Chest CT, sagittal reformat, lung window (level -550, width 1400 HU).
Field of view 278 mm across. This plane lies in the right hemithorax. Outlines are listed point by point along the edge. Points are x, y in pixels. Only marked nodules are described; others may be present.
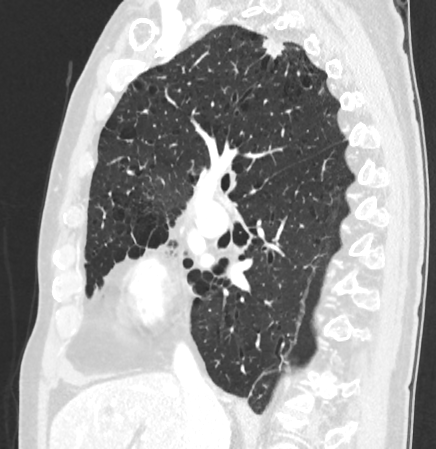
Description: There is a solid nodule in the right apical zone, posteriorly, measuring about 14 x 13 mm. It is dense throughout, with no ground-glass part. Its outline runs through 264,42 266,52 270,54 271,57 276,57 278,54 281,54 284,47 283,41 267,39.
Conclusion: Solid nodule in the apical zone of the right lung, 14 mm.